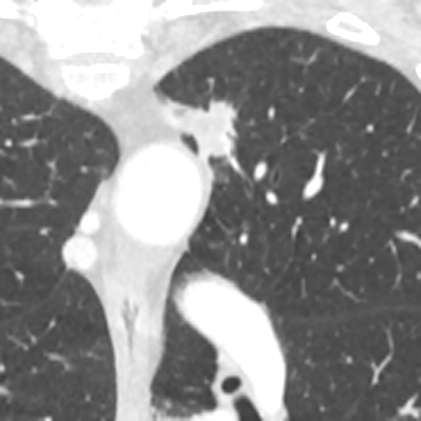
CT of the chest, enlarged coronal reconstruction, lung window settings.
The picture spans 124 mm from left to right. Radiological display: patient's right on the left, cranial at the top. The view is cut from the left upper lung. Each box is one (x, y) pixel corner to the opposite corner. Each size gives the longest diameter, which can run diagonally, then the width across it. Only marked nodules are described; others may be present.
A solid pulmonary nodule is seen in the upper zone of the left lung; it measures about 19 x 15 mm on this plane. It is dense throughout, with no ground-glass part. It lies within (179, 105) to (238, 155).